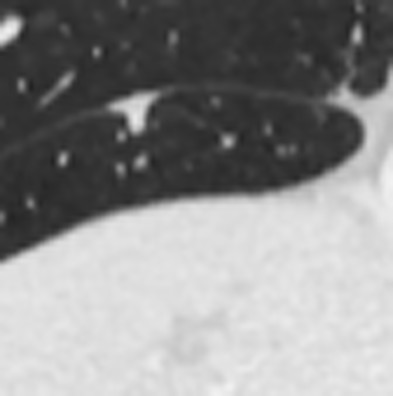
CT of the lungs, magnified coronal reconstruction, lung window.
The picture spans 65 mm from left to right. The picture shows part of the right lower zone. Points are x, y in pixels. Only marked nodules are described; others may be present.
Description: This plane shows two pulmonary nodules. (1) Solid nodule, 8 mm, in the lower zone of the right lung, at (136, 110). (2) 4 by 2 mm nodule in the right lung, at (344, 97).
IMPRESSION: Two pulmonary nodules, the largest 8 mm on this plane.